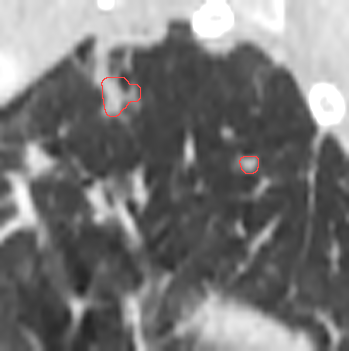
CT of the chest, magnified sagittal reformatted image, lung window.
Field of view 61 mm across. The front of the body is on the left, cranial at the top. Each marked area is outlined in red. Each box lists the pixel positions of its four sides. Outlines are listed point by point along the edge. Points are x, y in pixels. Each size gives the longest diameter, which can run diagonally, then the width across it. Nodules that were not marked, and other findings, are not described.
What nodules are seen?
This plane shows two pulmonary nodules. (1) 7 mm subsolid nodule, outline (123, 79) (103, 83) (110, 114) (138, 97) (138, 88). (2) Nodule, 3 mm, within left=241, top=158, right=256, bottom=171.